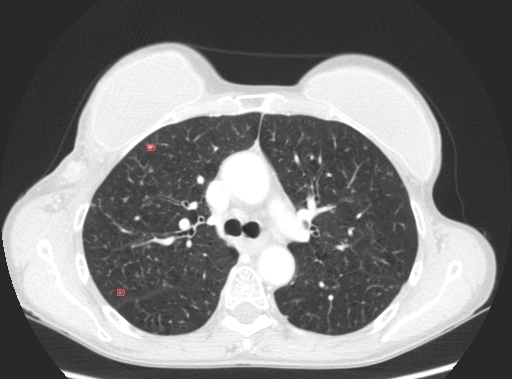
CT of the chest, contrast-enhanced, axial image, lung window settings.
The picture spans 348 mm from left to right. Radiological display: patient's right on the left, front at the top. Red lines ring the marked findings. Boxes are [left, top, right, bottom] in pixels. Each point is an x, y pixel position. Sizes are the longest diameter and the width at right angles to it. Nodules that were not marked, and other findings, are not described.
There are two pulmonary nodules on this slice. (1) Nodule, 4 mm, in the right lung, posteriorly, peripheral, at (120, 292). (2) 4 mm nodule in the right lung, anterior, peripheral, within [148, 145, 154, 149].